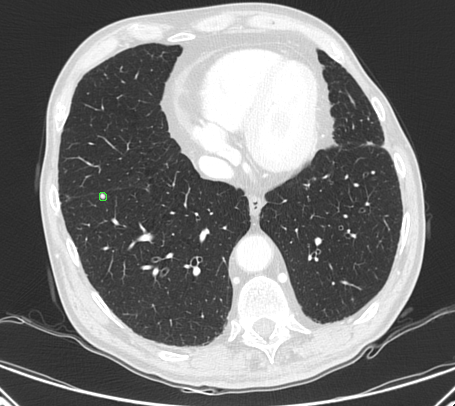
Thoracic CT, contrast-enhanced, transverse slice through the lower lungs, lung window settings.
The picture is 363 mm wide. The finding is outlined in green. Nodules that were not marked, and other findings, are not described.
{"findings": "Pulmonary nodule in the right lower zone, away from the chest wall, about 6 mm.", "impression": "Pulmonary nodule in the right lower zone, mean diameter 5 mm."}